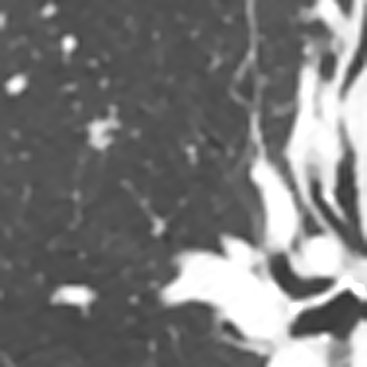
Thoracic CT, magnified axial slice, lung window (level -600, width 1600 HU).
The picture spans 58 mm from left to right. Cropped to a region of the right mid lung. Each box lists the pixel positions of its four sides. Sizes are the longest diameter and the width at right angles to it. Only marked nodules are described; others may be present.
{"findings": "Pulmonary nodule in the mid zone of the right lung, about 5 mm.", "position": "It lies within left=90, top=125, right=116, bottom=147."}